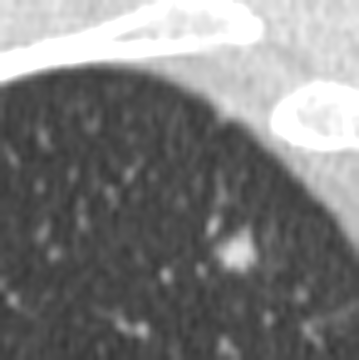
Thoracic CT, targeted sagittal reconstruction, lung window settings.
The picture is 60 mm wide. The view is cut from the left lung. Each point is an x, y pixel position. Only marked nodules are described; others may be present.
FINDINGS: There is a solid nodule in the left lung, measuring about 7 by 5 mm. It lies at (241, 254).
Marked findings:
Solid nodule in the left lung, 7 mm.